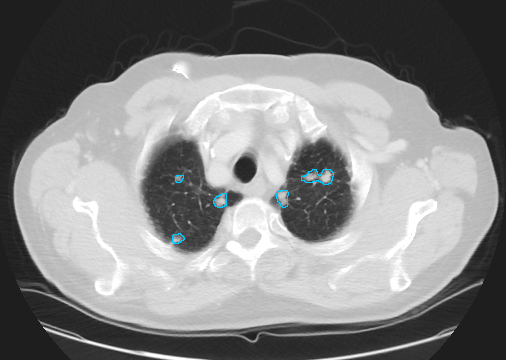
CT of the chest, contrast-enhanced, axial slice, lung window (level -450, width 1500 HU).
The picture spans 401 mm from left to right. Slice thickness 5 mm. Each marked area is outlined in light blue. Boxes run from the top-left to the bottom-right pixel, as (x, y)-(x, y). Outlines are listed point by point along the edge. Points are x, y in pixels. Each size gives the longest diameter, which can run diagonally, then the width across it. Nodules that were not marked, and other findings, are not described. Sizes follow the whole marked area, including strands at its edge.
Description: At least five nodules are seen on this slice. (1) Nodule, 8 by 6 mm, in the right upper zone, posterior, against the costal pleura, within (173, 234)-(183, 242). (2) 6 by 4 mm nodule in the upper zone of the right lung, surrounded by aerated lung, within (176, 176)-(182, 181). (3) 12 by 9 mm nodule in the right upper lung, within (214, 194)-(225, 206). (4) Nodule, 12 by 9 mm, in the upper zone of the left lung, against the mediastinum or hilum, within (277, 191)-(287, 206). (5) 25 by 13 mm irregular nodule or cluster of touching nodules in the left upper zone, outline (302, 177) (302, 179) (306, 181) (318, 179) (327, 183) (330, 181) (332, 173) (329, 170) (324, 170) (319, 177) (315, 170) (313, 170) (306, 176).
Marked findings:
Multiple pulmonary nodules in both lungs, up to 25 mm here.